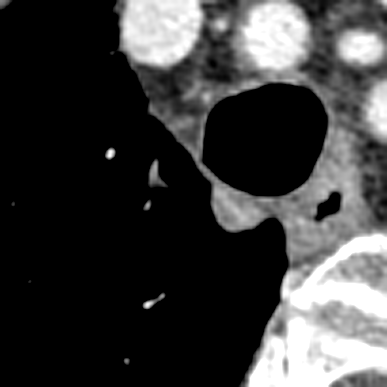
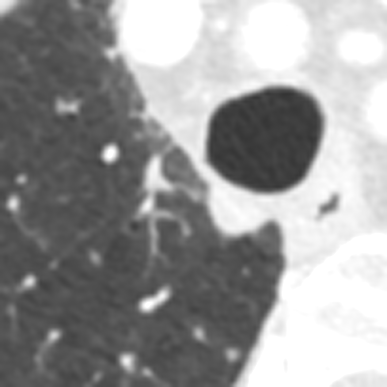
Chest CT, multiplanar views of a pulmonary nodule.
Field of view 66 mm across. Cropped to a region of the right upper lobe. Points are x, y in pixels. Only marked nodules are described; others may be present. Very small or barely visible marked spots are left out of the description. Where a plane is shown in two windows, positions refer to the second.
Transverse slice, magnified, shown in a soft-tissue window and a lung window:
Solid pulmonary nodule in the right upper lobe, against the mediastinum or hilum, about 1.2 x 0.7 cm. It is of uniform soft-tissue density and hides the vessels within it.
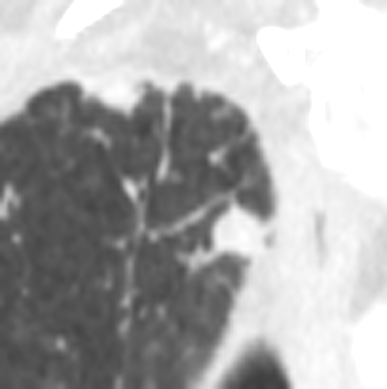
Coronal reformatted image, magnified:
There is a solid pulmonary nodule in the right upper lobe, measuring about 1.0 x 0.9 cm. Position: (237, 230).
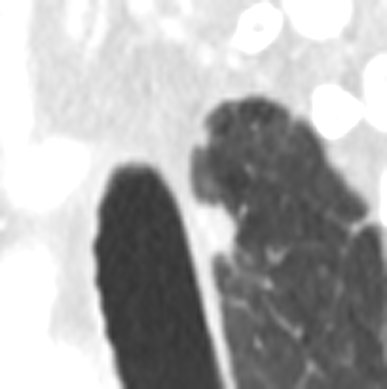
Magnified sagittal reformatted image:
Solid pulmonary nodule in the right upper lobe, about 1.0 x 0.8 cm. It lies at (220, 228).
Summary: Solid pulmonary nodule in the right upper lobe, up to 1.2 cm on these images.